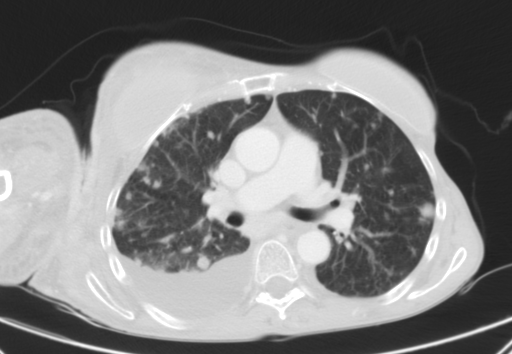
CT of the lungs, axial image, lung window (level -450, width 1500 HU).
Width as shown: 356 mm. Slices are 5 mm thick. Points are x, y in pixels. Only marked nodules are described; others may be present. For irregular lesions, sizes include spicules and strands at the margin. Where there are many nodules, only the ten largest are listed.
Findings: This slice shows many nodules. (1) 17 x 10 mm lesion in the right lung, at (120, 222). (2) Pulmonary nodule, 6 x 4 mm, in the right mid lung, posterior, in contact with the chest wall pleura, at (137, 260). (3) 22 x 14 mm cluster of touching nodules or irregular nodule in the right lung, at (144, 166). (4) 6 mm pulmonary nodule in the mid zone of the right lung, anterior, against the costal pleura, at (156, 145). (5) Elongated opacity, 25 x 7 mm, in the right mid zone, anteriorly, in contact with the chest wall pleura, at (186, 116). (6) 18 x 4 mm elongated opacity in the right mid zone, posterior, against the costal pleura, at (192, 270). (7) 11 x 10 mm pulmonary nodule in the right mid lung, posterior, at (204, 262). (8) Pulmonary nodule, 8 x 5 mm, in the mid zone of the right lung, anteriorly, at (210, 134). (9) 7 x 4 mm pulmonary nodule in the left mid zone, away from the chest wall, at (385, 170). (10) Pulmonary nodule, 12 x 11 mm, in the mid zone of the left lung, at (427, 210).
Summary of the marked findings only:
Multiple pulmonary nodules in both lungs, up to 25 mm here.